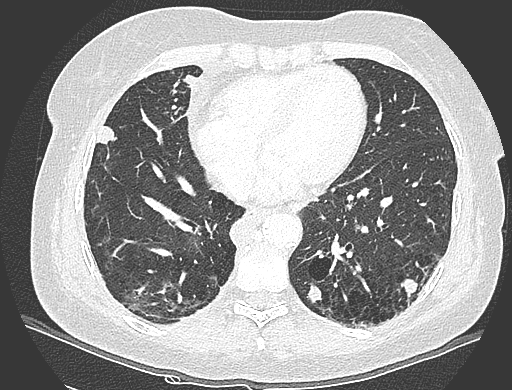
Chest CT, contrast-enhanced, transverse slice, lung window settings.
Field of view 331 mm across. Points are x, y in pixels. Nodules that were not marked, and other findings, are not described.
{"findings": "Five nodules are seen on this slice. (1) Nodule, 1.4 x 1.2 cm, in the right lower lung, anterior, against the costal pleura, at (105, 135). (2) 0.9 x 0.6 cm nodule in the right lower lung, anterior, at (189, 79). (3) 1.2 x 1.0 cm nodule in the left lower zone, posterior, at (314, 294). (4) 0.5 x 0.4 cm nodule in the left lower zone, at (358, 227). (5) 1.2 x 1.0 cm solid nodule in the left lower lobe, posteriorly, at (410, 286).", "impression": "Five pulmonary nodules in both lungs, the largest 1.4 cm on this slice."}